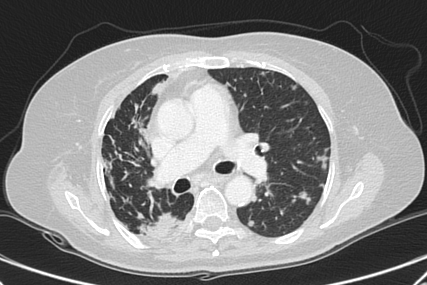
CT of the chest, series of seven axial images, cranial to caudal, lung window.
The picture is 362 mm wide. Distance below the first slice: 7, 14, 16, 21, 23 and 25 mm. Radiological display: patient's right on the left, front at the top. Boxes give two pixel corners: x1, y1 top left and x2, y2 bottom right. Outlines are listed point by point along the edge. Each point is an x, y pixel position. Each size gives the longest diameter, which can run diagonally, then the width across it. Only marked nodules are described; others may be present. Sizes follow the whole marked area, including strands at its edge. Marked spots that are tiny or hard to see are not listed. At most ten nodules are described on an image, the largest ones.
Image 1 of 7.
At least nine nodules are seen on this slice. (1) Nodule, 5 mm, in the left mid zone, posterior, within x1=248 y1=221 x2=254 y2=225. (2) 4 mm nodule in the left mid lung, anterior, at (262, 73). (3) Nodule, 2 mm, in the left mid zone, surrounded by aerated lung, at (282, 173). (4) 5 mm nodule in the left mid lung, anteriorly, in contact with the chest wall pleura, within x1=291 y1=85 x2=297 y2=89. (5) Solid nodule, 5 x 3 mm, in the left mid zone, posterior, at (294, 200). (6) 13 x 9 mm cluster of touching nodules or irregular nodule in the mid zone of the left lung, posterior, outline 300,192 300,195 298,197 302,199 306,198 308,200 306,204 308,205 309,204 308,202 311,199 306,197 307,194 304,191. (7) Nodule, 3 mm, in the left mid lung, at (314, 138). (8) Irregular nodule or cluster of touching nodules, 5 x 3 mm, in the left mid zone, at (320, 185). (9) Cluster of touching nodules or irregular nodule, 19 x 12 mm, in the left mid lung, within x1=316 y1=148 x2=330 y2=169.
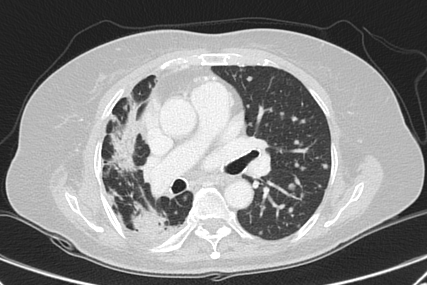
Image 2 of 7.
This slice shows many nodules. (1) Nodule, 5 mm, in the left mid zone, anterior, close to the pleura, within x1=246 y1=76 x2=252 y2=81. (2) Nodule, 5 mm, in the left mid zone, at (250, 124). (3) Nodule, 4 mm, in the mid zone of the left lung, posteriorly, at (261, 232). (4) 6 mm nodule in the mid zone of the left lung, posteriorly, surrounded by aerated lung, within x1=279 y1=204 x2=285 y2=209. (5) 5 mm nodule in the mid zone of the left lung, posteriorly, at (291, 209). (6) 5 mm nodule in the mid zone of the left lung, at (294, 118). (7) 13 x 7 mm cluster of touching nodules or irregular nodule in the left mid lung, posterior, within x1=288 y1=179 x2=300 y2=190. (8) Nodule, 5 mm, in the mid zone of the left lung, at (297, 142). (9) 11 x 5 mm cluster of touching nodules or irregular nodule in the left mid lung, away from the chest wall, within x1=295 y1=163 x2=306 y2=170. (10) Nodule, 6 mm, in the left mid lung, within x1=321 y1=164 x2=328 y2=169.
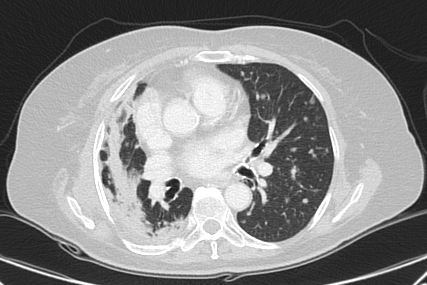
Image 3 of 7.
At least 11 nodules are seen on this slice. (1) Nodule, 3 mm, in the left mid lung, posterior, at (244, 221). (2) 6 mm nodule in the left mid zone, anterior, away from the chest wall, at (263, 96). (3) Nodule, 6 x 4 mm, in the left mid zone, posteriorly, surrounded by aerated lung, at (288, 200). (4) Nodule, 4 mm, in the left mid zone, posteriorly, close to the pleura, at (288, 221). (5) 5 mm nodule in the left mid zone, away from the chest wall, at (293, 150). (6) 12 x 10 mm cluster of touching nodules or irregular nodule in the left mid zone, posterior, outline 295,167 292,172 290,173 292,174 293,180 295,178 295,174 297,172 299,175 302,173 301,171 297,172 295,170. (7) 6 x 4 mm nodule in the mid zone of the left lung, posteriorly, close to the pleura, within x1=302 y1=199 x2=308 y2=203. (8) 6 mm nodule in the left mid zone, anteriorly, at (312, 102). (9) Nodule, 4 mm, in the mid zone of the left lung, at (315, 138). (10) Nodule, 4 mm, in the left mid zone, at (315, 191).
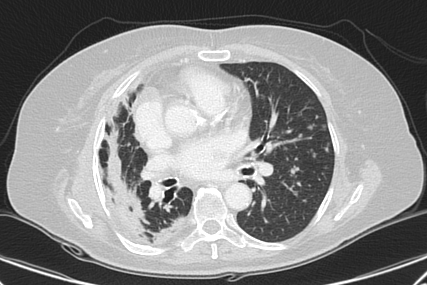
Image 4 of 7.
At least five nodules are seen on this slice. (1) Solid nodule, 7 mm, in the left mid lung, posteriorly, within x1=291 y1=166 x2=299 y2=174. (2) Nodule, 4 mm, in the left mid zone, posteriorly, at (305, 201). (3) 11 x 6 mm irregular nodule or cluster of touching nodules in the mid zone of the left lung, anterior, within x1=305 y1=95 x2=314 y2=104. (4) Cluster of touching nodules or irregular nodule, 7 mm, in the left mid zone, within x1=309 y1=149 x2=316 y2=157. (5) Nodule, 4 mm, in the mid zone of the left lung, at (314, 124).
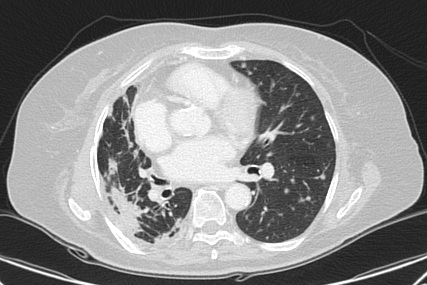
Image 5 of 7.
Four nodules are seen on this slice. (1) Nodule, 5 mm, in the mid zone of the left lung, anterior, at (244, 65). (2) 4 mm nodule in the mid zone of the left lung, posteriorly, away from the chest wall, at (287, 190). (3) 5 mm nodule in the left mid zone, posterior, peripheral, at (308, 198). (4) 5 mm nodule in the mid zone of the left lung, close to the pleura, at (323, 177).
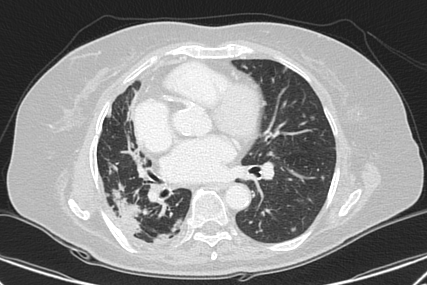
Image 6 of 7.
There are three pulmonary nodules on this slice. (1) Nodule, 5 mm, in the left lung, at (270, 153). (2) 5 mm nodule in the left lung, posterior, close to the pleura, at (293, 229). (3) Nodule, 3 mm, in the left mid lung, at (323, 178).
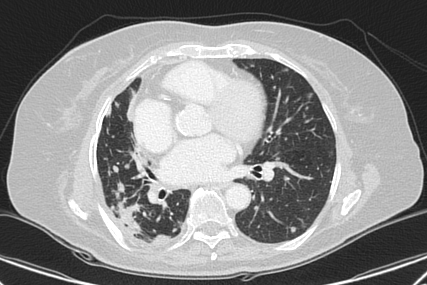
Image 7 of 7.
At least three nodules are seen on this slice. (1) 4 mm nodule in the left lung, posterior, at (256, 207). (2) Nodule, 5 mm, in the left lung, posteriorly, close to the pleura, at (294, 230). (3) 5 x 3 mm irregular nodule or cluster of touching nodules in the left lung, anteriorly, subpleural, at (311, 94).
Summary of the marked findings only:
These slices show multiple nodules in the left lung.